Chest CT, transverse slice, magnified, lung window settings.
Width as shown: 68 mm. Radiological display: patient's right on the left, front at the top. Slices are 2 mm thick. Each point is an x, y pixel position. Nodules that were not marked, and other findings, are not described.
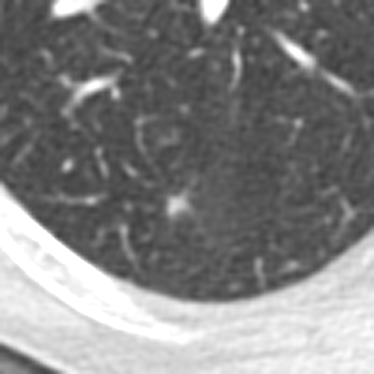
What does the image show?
This slice shows a nodule of about 0.4 x 0.4 cm in the lung.
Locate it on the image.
Location on the image: (177, 204).